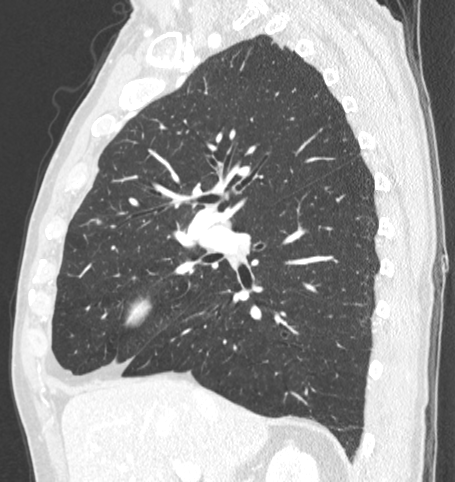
CT of the chest with intravenous contrast, sagittal reformat, lung window.
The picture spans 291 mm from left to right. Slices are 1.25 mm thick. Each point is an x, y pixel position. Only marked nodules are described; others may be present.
Findings: A nodule is seen in the upper lobe, posteriorly; it measures about 0.3 x 0.2 cm on this plane. Position: (282, 47).